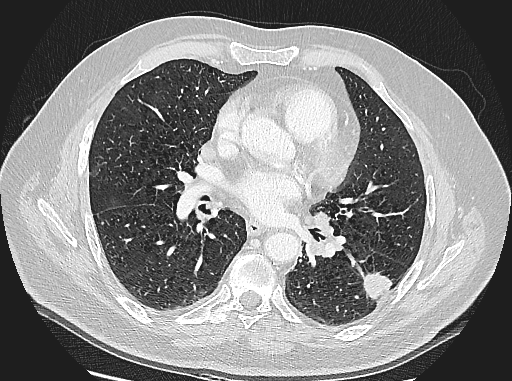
Thoracic CT, an overview slice, then enlarged views.
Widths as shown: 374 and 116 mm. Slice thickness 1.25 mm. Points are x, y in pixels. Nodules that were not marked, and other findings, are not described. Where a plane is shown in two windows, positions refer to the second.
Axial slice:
This slice shows a solid nodule of about 22 x 20 mm in the mid zone of the left lung, posterior, in contact with the chest wall pleura. It lies at (376, 285).
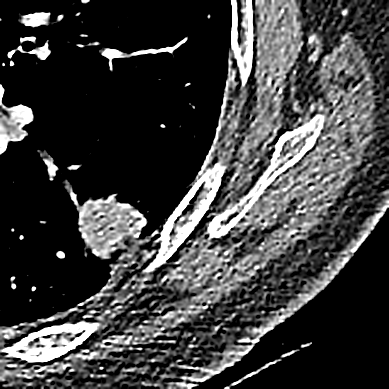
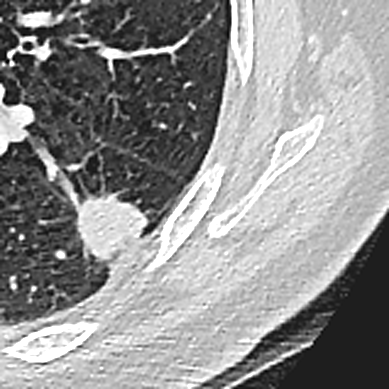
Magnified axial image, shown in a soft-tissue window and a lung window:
Solid nodule in the left mid zone, in contact with the chest wall pleura, about 22 x 20 mm. It is of soft-tissue attenuation, about 100 HU.
Conclusion: Solid nodule in the left mid lung, up to 22 mm on these images.